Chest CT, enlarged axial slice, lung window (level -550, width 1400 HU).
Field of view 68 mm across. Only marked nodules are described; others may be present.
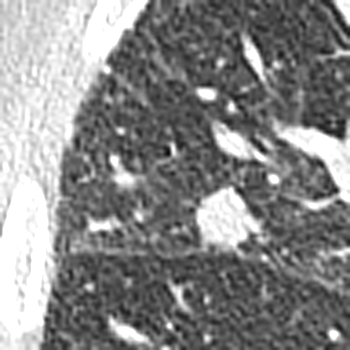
On this image: This slice shows a solid nodule of about 12 x 11 mm in the lung, surrounded by aerated lung.
IMPRESSION: 12 mm solid nodule in the lung.